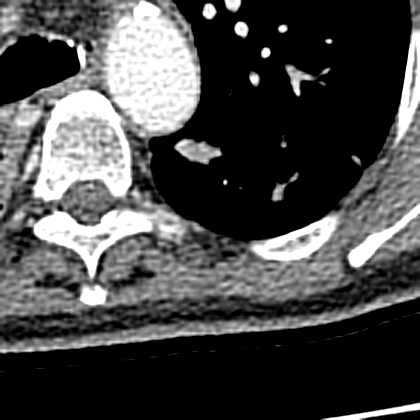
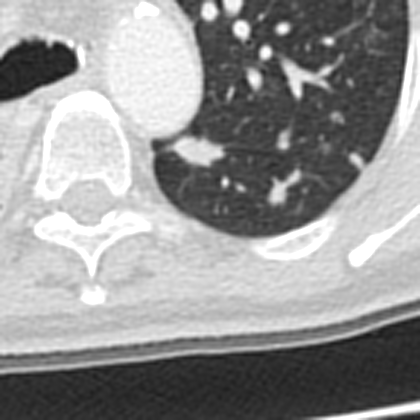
Thoracic CT, enlarged axial slice, mediastinal window, then lung window.
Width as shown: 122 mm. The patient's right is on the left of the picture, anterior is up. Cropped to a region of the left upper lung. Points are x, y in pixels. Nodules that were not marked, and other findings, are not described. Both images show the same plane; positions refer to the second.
This slice shows at least six nodules. (1) 18 x 9 mm solid nodule in the left upper lung, at (201, 153). (2) Irregular nodule or cluster of touching nodules, 8 x 6 mm, in the left lung, at (279, 196). (3) 4 mm nodule in the left lung, away from the chest wall, at (327, 71). (4) 3 mm nodule in the left lung, at (328, 147). (5) 4 mm nodule in the left lung, at (338, 117). (6) Nodule, 6 mm, in the left lung, abutting the pleura, at (356, 160).